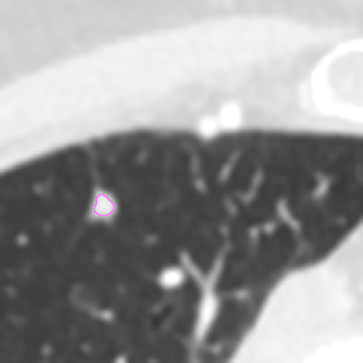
CT of the chest, enlarged axial slice, lung window settings.
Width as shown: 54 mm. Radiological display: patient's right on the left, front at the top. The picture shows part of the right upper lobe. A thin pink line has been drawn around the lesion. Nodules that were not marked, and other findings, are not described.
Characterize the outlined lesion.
This slice shows a nodule of about 3 mm in the right upper lobe.